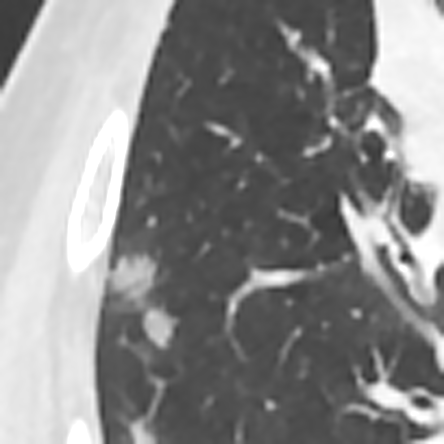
Thoracic CT, axial slice, magnified, lung window.
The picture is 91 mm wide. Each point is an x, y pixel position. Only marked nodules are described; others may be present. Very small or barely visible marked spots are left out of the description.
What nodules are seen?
This slice shows at least two nodules. (1) 1.0 x 0.9 cm subsolid nodule, at (133, 278). (2) Subsolid nodule, 0.9 x 0.6 cm, at (160, 326).